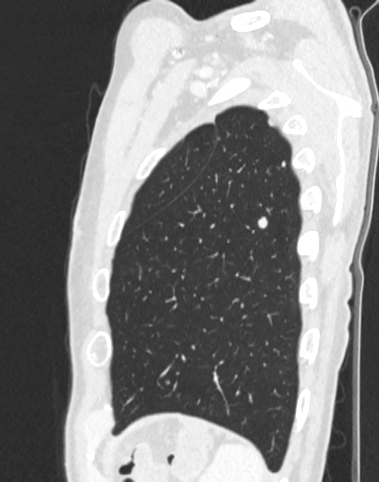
CT of the chest with intravenous contrast, sagittal reformatted image, lung window.
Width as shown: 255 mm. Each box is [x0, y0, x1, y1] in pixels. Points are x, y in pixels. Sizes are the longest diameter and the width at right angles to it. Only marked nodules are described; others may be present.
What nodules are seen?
There are two pulmonary nodules on this plane. (1) 0.8 x 0.7 cm solid nodule in the mid zone, within [259, 217, 267, 227]. (2) Solid nodule, 0.4 x 0.3 cm, in the upper lung, posterior, at (271, 121).